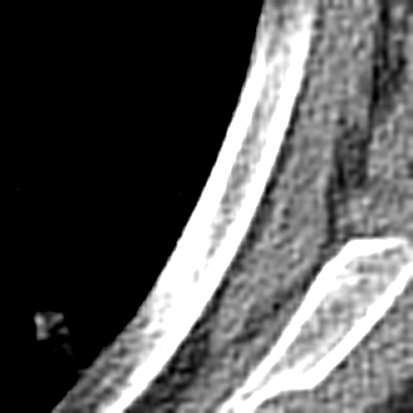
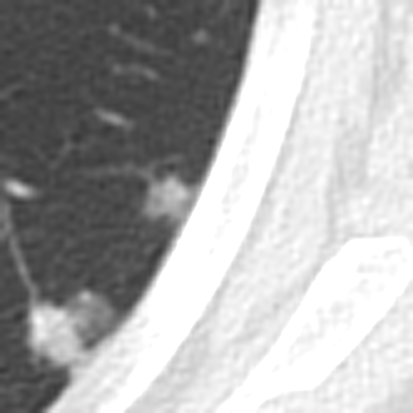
Chest CT, axial slice, magnified, shown in a soft-tissue window and a lung window.
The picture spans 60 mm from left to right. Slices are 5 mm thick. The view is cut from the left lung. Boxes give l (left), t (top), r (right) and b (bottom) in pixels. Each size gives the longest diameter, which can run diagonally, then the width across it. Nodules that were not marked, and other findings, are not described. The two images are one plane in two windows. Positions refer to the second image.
Findings: There are two pulmonary nodules on this slice. (1) 14 x 10 mm nodule in the left lung, within l=30, t=289, r=118, b=372. (2) Nodule, 8 x 6 mm, in the left lung, within l=144, t=179, r=193, b=228.
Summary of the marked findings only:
Two pulmonary nodules, the largest 14 mm on this slice.